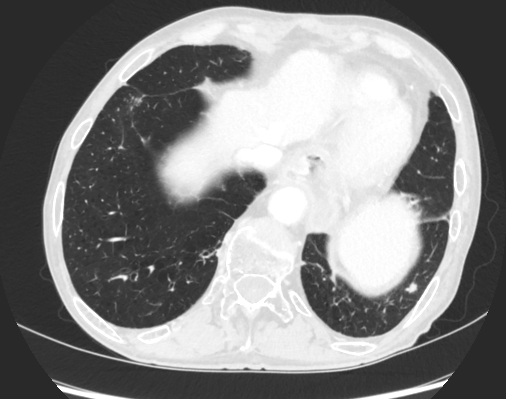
CT of the lungs with intravenous contrast, axial slice, lung window (level -550, width 1400 HU).
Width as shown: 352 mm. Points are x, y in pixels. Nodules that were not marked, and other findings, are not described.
On this image: Solid pulmonary nodule in the left lung, posterior, about 9 by 7 mm. It is dense throughout, with no ground-glass part. Location on the image: (413, 287).